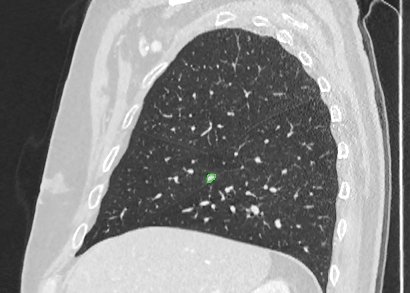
Thoracic CT with intravenous contrast, sagittal reformat, lung window settings.
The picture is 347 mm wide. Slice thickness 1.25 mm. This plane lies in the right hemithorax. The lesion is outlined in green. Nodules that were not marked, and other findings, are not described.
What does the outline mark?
There is a solid nodule in the right lung, measuring about 7 x 4 mm.
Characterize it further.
It is dense throughout, with no ground-glass part.